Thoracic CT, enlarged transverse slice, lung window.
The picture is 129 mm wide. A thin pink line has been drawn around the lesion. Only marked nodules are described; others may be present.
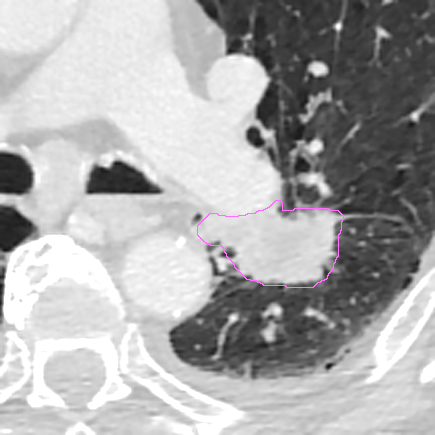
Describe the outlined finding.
This slice shows a solid mass of about 4.3 x 2.6 cm in the lung, against the mediastinum or hilum.
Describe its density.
It is of uniform soft-tissue density and hides the vessels within it.